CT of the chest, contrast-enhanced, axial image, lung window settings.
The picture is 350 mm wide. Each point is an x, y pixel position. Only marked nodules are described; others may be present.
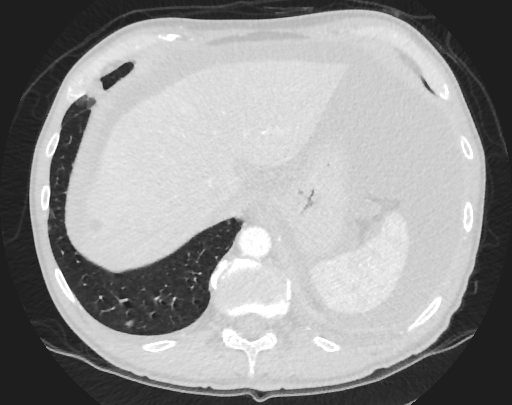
Description: This slice shows two pulmonary nodules. (1) 1.6 x 1.3 cm nodule in the right basal lung, anterior, at (96, 91). (2) 0.6 x 0.4 cm nodule in the right basal lung, posterior, at (130, 323).
Conclusion: Multiple pulmonary nodules in the right lung, up to 1.6 cm here.